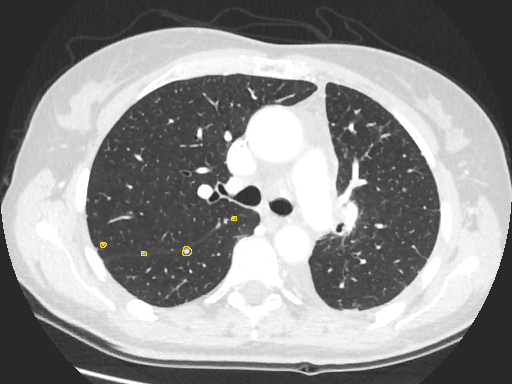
CT of the lungs, transverse slice, lung window (level -550, width 1400 HU).
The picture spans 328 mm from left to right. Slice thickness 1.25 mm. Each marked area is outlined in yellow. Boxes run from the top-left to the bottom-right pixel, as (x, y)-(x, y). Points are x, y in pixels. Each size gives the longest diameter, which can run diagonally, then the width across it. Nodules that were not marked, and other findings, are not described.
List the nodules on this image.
This slice shows four pulmonary nodules. (1) Lung nodule, 0.3 x 0.2 cm, in the mid zone of the right lung, posterior, at (103, 244). (2) 0.3 x 0.2 cm lung nodule in the mid zone of the right lung, posteriorly, surrounded by aerated lung, at (143, 253). (3) 0.5 x 0.5 cm lung nodule in the right mid zone, posteriorly, away from the chest wall, within (183, 247)-(190, 254). (4) 0.3 x 0.2 cm lung nodule in the right mid lung, at (234, 218).